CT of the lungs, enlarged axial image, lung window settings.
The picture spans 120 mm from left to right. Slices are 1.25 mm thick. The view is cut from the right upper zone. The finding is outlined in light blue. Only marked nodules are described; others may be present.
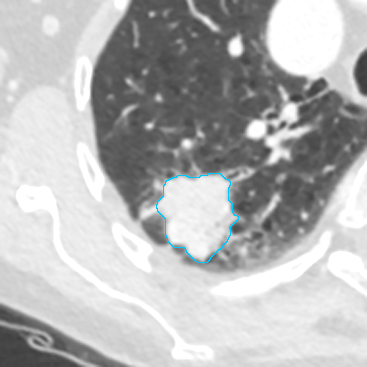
There is a solid mass in the right upper zone, measuring about 29 x 24 mm.